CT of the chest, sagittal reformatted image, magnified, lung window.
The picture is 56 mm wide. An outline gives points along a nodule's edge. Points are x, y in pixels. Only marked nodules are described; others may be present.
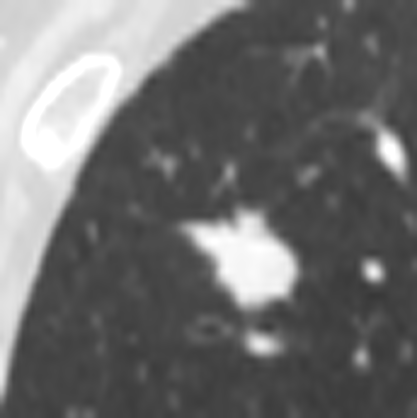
On this image: A solid nodule is seen in the lung; it measures about 13 x 11 mm on this plane. It is dense throughout, with no ground-glass part. Its edge follows (242, 214) (234, 231) (208, 232) (202, 241) (242, 304) (258, 306) (280, 293) (292, 261) (262, 214).
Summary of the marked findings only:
Solid nodule in the lung, 13 mm.